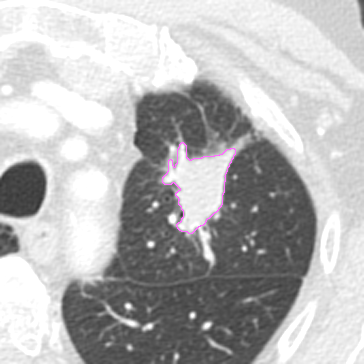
Thoracic CT, axial image, magnified, lung window settings.
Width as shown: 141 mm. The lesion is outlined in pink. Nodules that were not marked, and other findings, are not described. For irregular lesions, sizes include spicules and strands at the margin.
On this image: This slice shows an irregular solid mass of about 37 by 26 mm in the lung. It is dense throughout, with no ground-glass part.